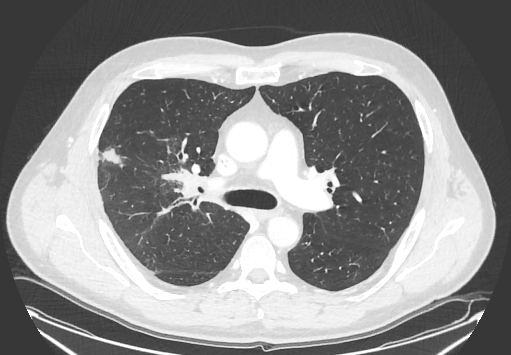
CT of the chest, contrast-enhanced, an overview slice, then enlarged views.
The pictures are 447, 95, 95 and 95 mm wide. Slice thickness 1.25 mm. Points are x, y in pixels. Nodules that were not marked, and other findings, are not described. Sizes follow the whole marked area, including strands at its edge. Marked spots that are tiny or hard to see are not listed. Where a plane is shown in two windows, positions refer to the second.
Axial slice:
There are two pulmonary lesions on this slice. (1) 15 x 10 mm solid nodule in the right lung, at (110, 156). (2) Solid mass, 40 x 23 mm, in the right lung, at (191, 183).
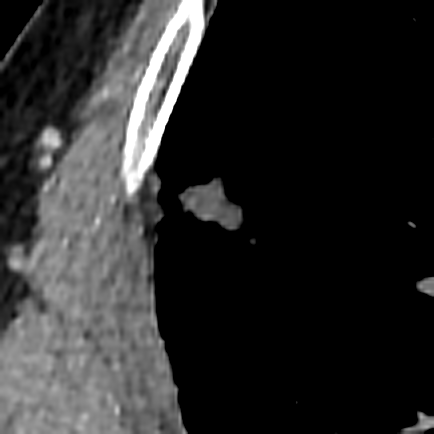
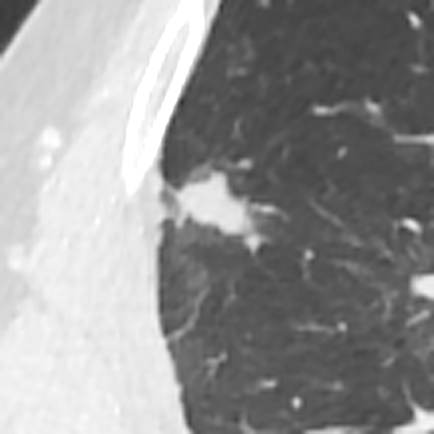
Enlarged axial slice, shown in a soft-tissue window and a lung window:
This slice shows a solid nodule of about 15 x 10 mm in the lung. It is dense throughout, with no ground-glass part.
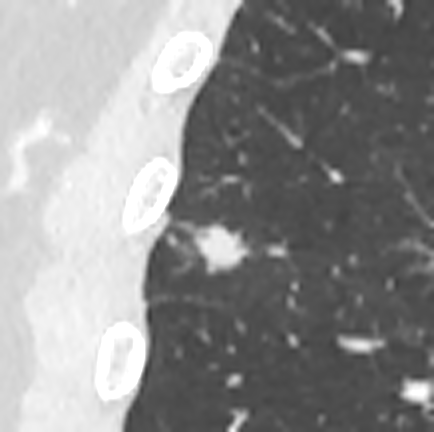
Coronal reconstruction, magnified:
Solid nodule in the lung, about 9 mm. Position: (223, 254).
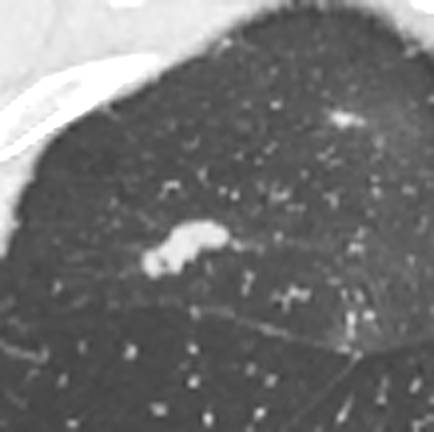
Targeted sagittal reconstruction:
This plane shows a solid nodule of about 20 x 8 mm in the lung.
Impression: Multiple pulmonary lesions in the right lung.